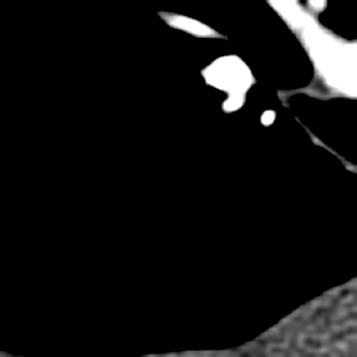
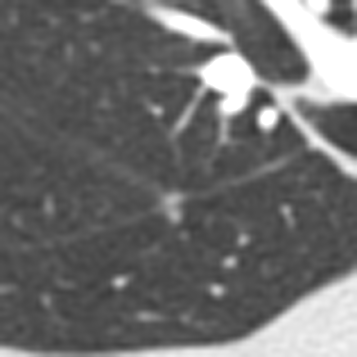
CT of the chest, one nodule in several planes.
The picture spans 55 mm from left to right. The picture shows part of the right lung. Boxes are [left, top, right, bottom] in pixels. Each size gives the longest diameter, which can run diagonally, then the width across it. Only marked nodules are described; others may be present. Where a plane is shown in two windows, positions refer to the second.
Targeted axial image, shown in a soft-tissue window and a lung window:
A nodule is seen in the right lung, away from the chest wall; it measures about 0.5 x 0.3 cm on this slice. Its bounding box is [167, 195, 184, 225].
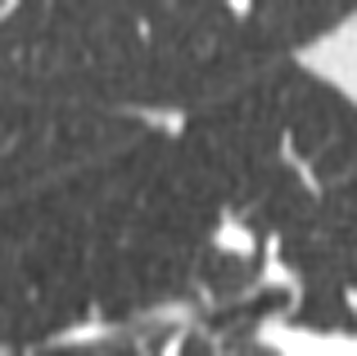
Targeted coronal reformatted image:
This plane shows a nodule of about 0.3 x 0.3 cm in the right lung. It lies within [167, 117, 184, 135].
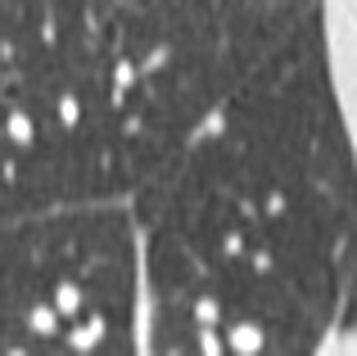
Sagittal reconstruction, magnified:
There is a nodule in the right lung, measuring about 0.4 x 0.3 cm. Its bounding box is [201, 117, 224, 135].
Conclusion: Nodule in the right lung. It has a volume of about 29 mm³ and a craniocaudal extent of 3 mm.